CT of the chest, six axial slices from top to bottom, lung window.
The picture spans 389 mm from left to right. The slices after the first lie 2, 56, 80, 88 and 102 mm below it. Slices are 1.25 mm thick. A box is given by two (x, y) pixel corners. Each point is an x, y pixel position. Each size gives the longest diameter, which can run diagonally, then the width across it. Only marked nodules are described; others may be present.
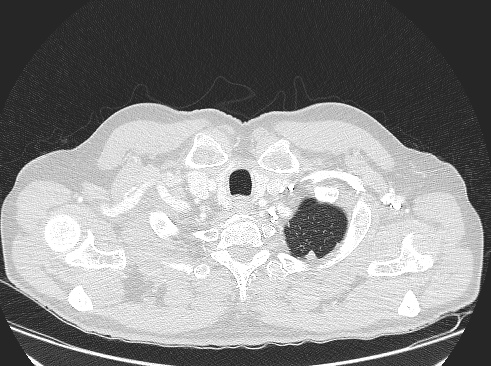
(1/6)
This slice shows a solid lesion of about 11 x 7 mm in the left apical zone, posterior, against the costal pleura. It is dense throughout, with no ground-glass part. Location on the image: (305, 252)-(318, 260).
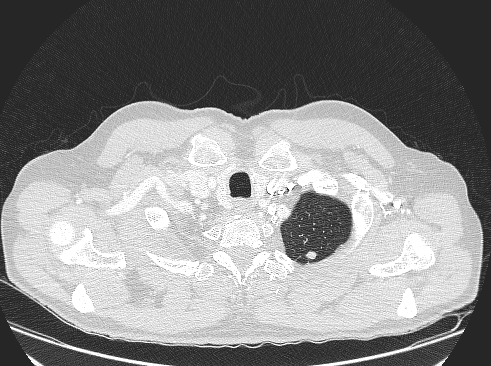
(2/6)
Solid lesion in the left apical lung, posterior, in contact with the chest wall pleura, about 9 x 6 mm. Position: (306, 252)-(317, 258).
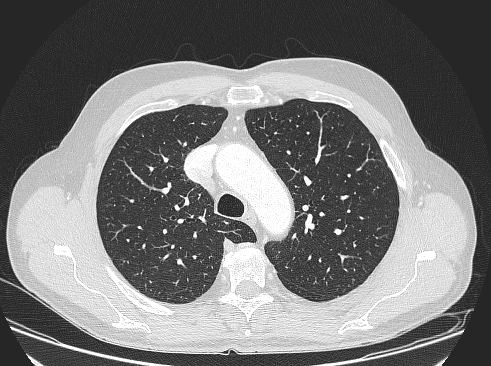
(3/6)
No nodule is marked on this slice.
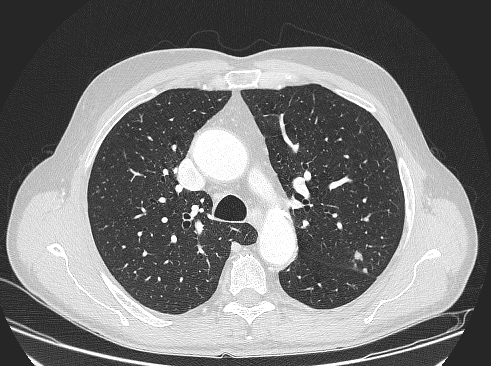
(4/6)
This slice shows two pulmonary nodules. (1) 6 mm solid pulmonary nodule in the left lung, posterior, within (355, 251)-(361, 258). (2) Pulmonary nodule, 5 x 3 mm, in the left lung, posterior, close to the pleura, at (364, 270).
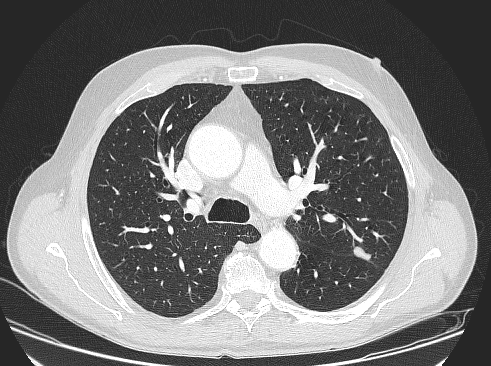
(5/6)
There is a solid pulmonary nodule in the left lung, posteriorly, measuring about 16 x 8 mm. Position: (354, 247)-(371, 260).
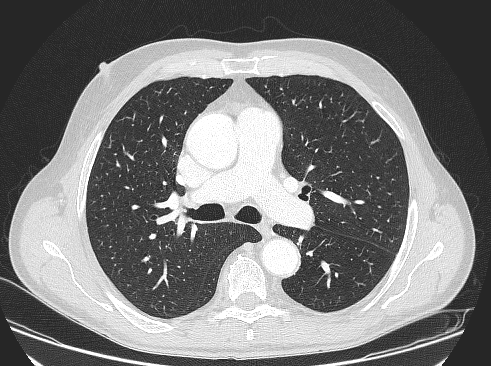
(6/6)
No marked nodule on this slice.
Summary: These slices show three nodules in the left lung.